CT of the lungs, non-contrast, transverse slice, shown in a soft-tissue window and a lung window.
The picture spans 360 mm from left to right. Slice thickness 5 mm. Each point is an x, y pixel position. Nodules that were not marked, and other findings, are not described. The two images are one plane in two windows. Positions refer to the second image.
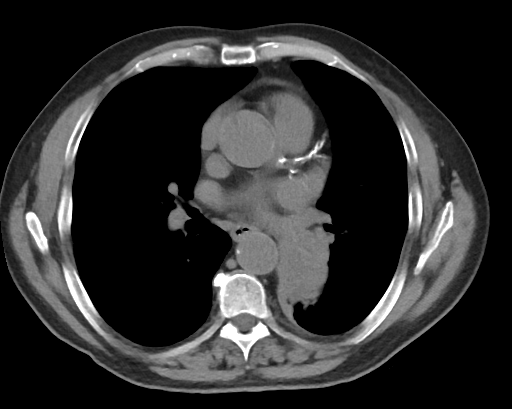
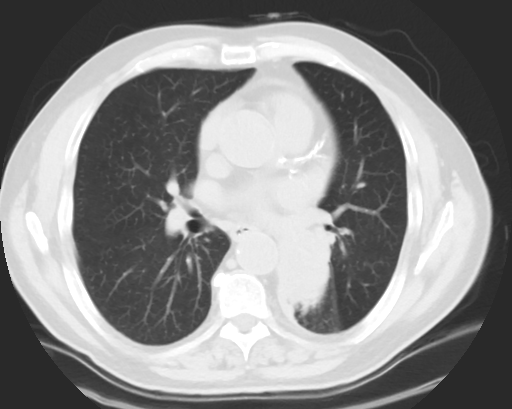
FINDINGS: A solid lung mass is seen in the left lung, posteriorly; it measures about 7.5 x 4.5 cm on this slice. It is dense throughout, with no ground-glass part. It is of soft-tissue attenuation, about 30 HU. It lies at (304, 250).
Conclusion: Left lung: solid lung mass, 7.5 cm.